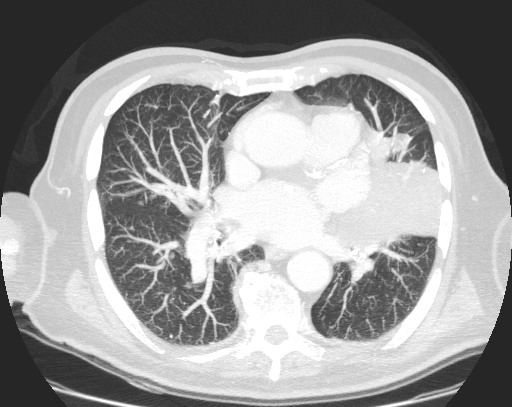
CT of the lungs with intravenous contrast, axial maximum intensity projection, 10 mm slab, lung window (level -500, width 1500 HU).
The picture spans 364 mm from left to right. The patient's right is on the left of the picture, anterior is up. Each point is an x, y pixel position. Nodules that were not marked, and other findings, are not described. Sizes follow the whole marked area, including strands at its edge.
FINDINGS: Solid mass in the left mid zone, about 91 by 77 mm. Position: (398, 199).
Conclusion: Solid mass in the mid zone of the left lung, 91 mm.